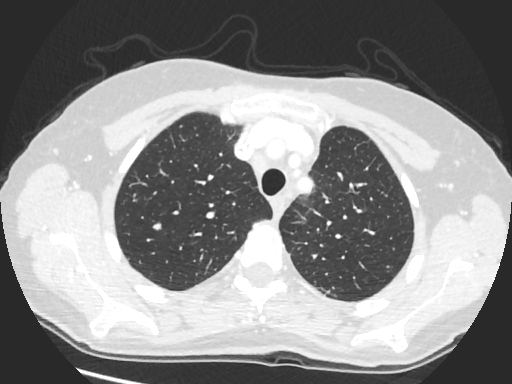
CT of the lungs with intravenous contrast, whole-chest slice followed by magnified views.
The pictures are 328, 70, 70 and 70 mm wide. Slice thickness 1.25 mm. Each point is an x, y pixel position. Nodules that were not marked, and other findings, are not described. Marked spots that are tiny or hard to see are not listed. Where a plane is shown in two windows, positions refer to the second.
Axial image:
This slice shows a pulmonary nodule of about 0.6 x 0.6 cm in the upper zone of the right lung, surrounded by aerated lung. Position: (157, 227).
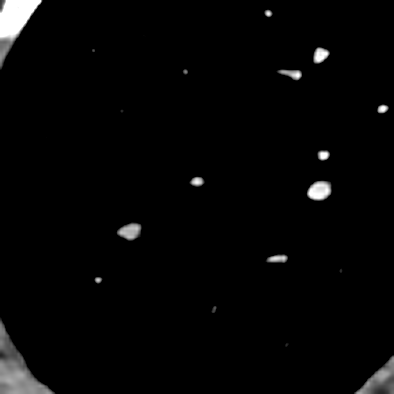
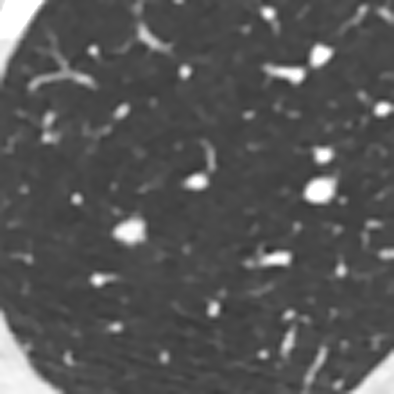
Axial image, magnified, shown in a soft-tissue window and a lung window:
This slice shows a pulmonary nodule of about 0.6 x 0.6 cm in the right upper lung, surrounded by aerated lung. It lies at (130, 234).
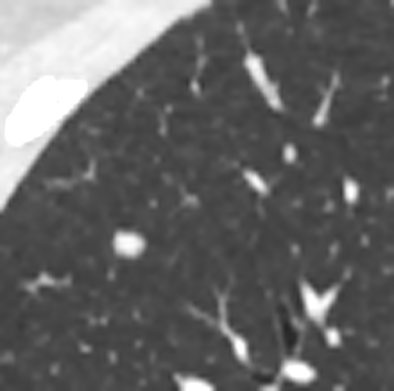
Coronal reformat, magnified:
Pulmonary nodule in the right upper lung, about 0.6 x 0.6 cm. Location on the image: (130, 243).
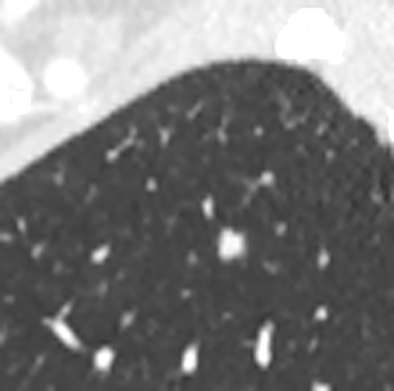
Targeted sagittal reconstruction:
Pulmonary nodule in the upper zone of the right lung, about 0.6 x 0.6 cm. It lies at (233, 244).
IMPRESSION: Pulmonary nodule in the right upper zone. It measures 0.6 x 0.6 cm on its widest slice and 5 mm from top to bottom, volume about 92 mm³.